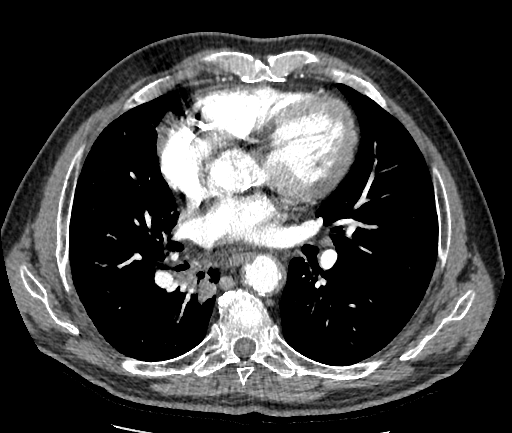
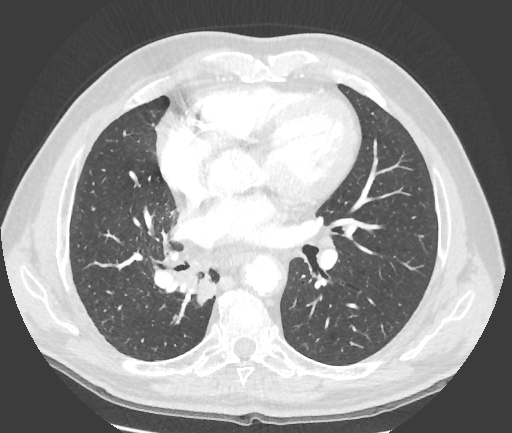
CT of the chest, transverse slice, shown in a soft-tissue window and a lung window.
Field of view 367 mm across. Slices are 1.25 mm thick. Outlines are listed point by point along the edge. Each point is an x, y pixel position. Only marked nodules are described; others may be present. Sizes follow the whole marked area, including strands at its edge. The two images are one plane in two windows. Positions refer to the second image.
{"findings": "A lobulated or irregular solid mass is seen in the right mid lung, posterior, against the mediastinum or hilum; it measures about 35 x 22 mm on this slice.", "appearance": "On the soft-tissue window it remains visible, about 60 HU.", "position": "Its edge follows 173,271 174,281 196,292 198,303 203,305 215,295 217,287 212,284 207,274 205,279 199,278 198,276 202,271 192,264 192,266 184,272.", "impression": "Solid mass in the right mid zone, 35 mm."}